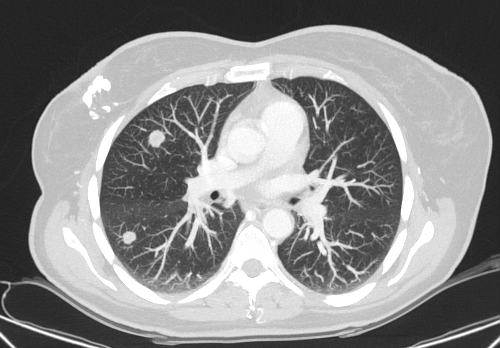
Thoracic CT with intravenous contrast, 10 mm axial MIP, lung window.
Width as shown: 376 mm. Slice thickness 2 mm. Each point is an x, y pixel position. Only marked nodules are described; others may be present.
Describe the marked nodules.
There are two pulmonary nodules on this projection. (1) 12 x 10 mm solid nodule in the mid zone of the right lung, posterior, at (128, 238). (2) Solid nodule, 14 x 13 mm, in the right mid lung, anterior, at (156, 138).